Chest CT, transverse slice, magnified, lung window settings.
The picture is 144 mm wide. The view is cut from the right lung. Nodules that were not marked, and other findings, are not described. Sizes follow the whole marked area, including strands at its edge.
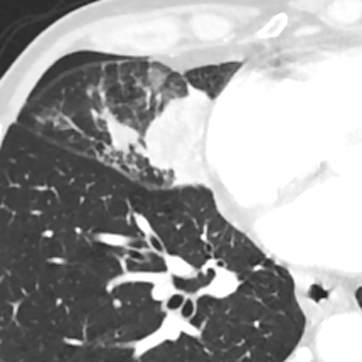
There is a group of merging nodules or irregular mass in the right lung, measuring about 42 x 33 mm.